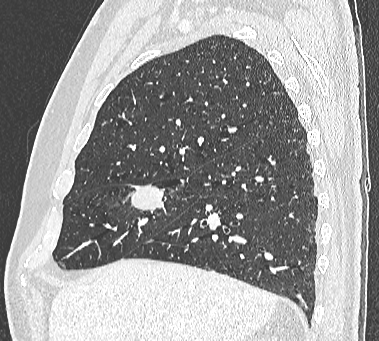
Chest CT with intravenous contrast, sagittal reformat, lung window (level -600, width 1600 HU).
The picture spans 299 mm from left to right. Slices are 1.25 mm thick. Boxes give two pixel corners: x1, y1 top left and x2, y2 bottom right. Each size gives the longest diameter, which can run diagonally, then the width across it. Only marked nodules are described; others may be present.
- Findings: There is a solid mass in the lung, measuring about 31 by 21 mm.
- Position: Its bounding box is x1=124 y1=184 x2=163 y2=210.